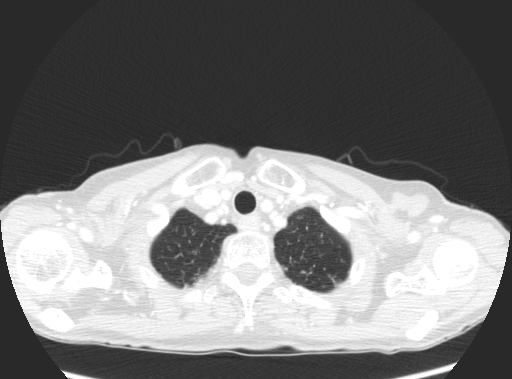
CT of the lungs, axial image, lung window.
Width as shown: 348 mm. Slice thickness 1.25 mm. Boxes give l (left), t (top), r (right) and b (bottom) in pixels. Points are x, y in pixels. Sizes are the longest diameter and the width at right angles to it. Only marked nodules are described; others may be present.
FINDINGS: There are two pulmonary nodules on this slice. (1) Nodule, 4 mm, in the left upper zone, posterior, abutting the mediastinal or hilar structures, at (285, 269). (2) Nodule, 4 x 2 mm, in the upper zone of the left lung, posteriorly, close to the pleura, within l=300, t=271, r=306, b=274.
Impression: Multiple pulmonary nodules in the left lung, up to 4 mm here.